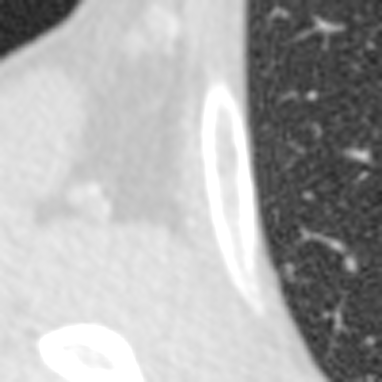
Chest CT, enlarged transverse slice, lung window.
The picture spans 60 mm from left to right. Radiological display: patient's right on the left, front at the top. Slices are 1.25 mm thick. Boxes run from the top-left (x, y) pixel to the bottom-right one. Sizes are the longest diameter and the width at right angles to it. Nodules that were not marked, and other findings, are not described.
Findings: There is a nodule in the lung, measuring about 4 by 2 mm. It lies within (287, 264) to (297, 285).